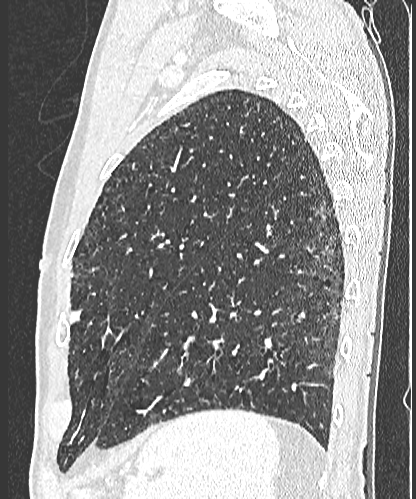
CT of the chest, contrast-enhanced, sagittal reformatted image, lung window.
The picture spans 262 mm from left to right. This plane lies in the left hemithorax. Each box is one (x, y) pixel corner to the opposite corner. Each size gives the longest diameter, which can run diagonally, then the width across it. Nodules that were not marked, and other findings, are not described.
- Findings: This plane shows a solid nodule of about 0.9 x 0.7 cm in the left lung, anteriorly.
- Appearance: It is dense throughout, with no ground-glass part.
- Position: It lies within (70, 311) to (80, 322).
- Impression: Solid nodule in the left lung, mean diameter 0.8 cm.